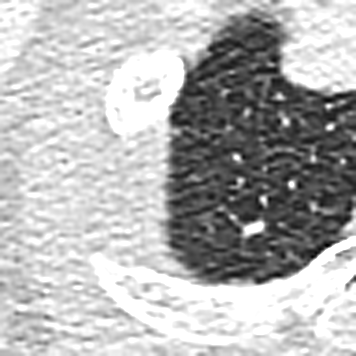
Thoracic CT, targeted axial image, lung window (level -500, width 1500 HU).
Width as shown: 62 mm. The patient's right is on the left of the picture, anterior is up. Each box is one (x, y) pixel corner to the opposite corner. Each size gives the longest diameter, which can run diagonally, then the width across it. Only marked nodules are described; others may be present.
Nodule in the lung, about 0.4 x 0.2 cm. It lies within (245, 223) to (266, 236).